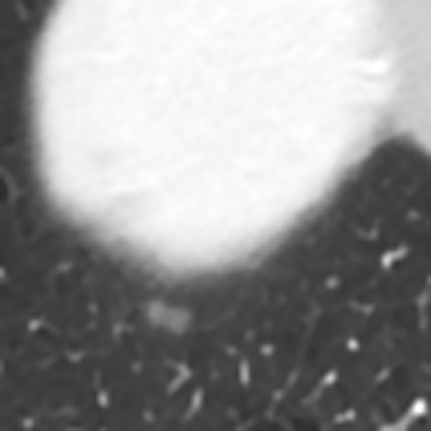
CT of the lungs, magnified axial image, lung window.
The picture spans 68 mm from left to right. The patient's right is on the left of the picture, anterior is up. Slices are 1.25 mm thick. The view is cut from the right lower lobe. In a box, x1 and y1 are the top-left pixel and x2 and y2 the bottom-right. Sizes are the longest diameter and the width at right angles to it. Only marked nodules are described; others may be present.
Description: A nodule is seen in the right lower lobe; it measures about 0.7 x 0.4 cm on this slice. Location on the image: x1=150 y1=302 x2=190 y2=332.